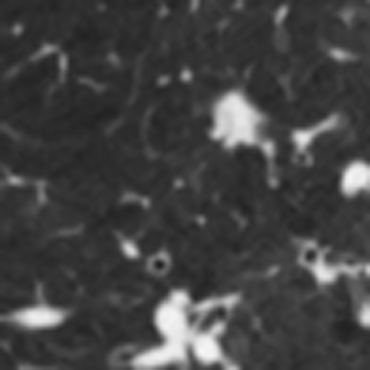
CT of the lungs, targeted transverse slice, lung window.
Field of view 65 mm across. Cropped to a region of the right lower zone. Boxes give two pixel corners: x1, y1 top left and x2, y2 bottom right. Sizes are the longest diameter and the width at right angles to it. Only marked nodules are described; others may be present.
This slice shows a solid pulmonary nodule of about 9 by 7 mm in the lower zone of the right lung. It lies within x1=217 y1=98 x2=256 y2=142.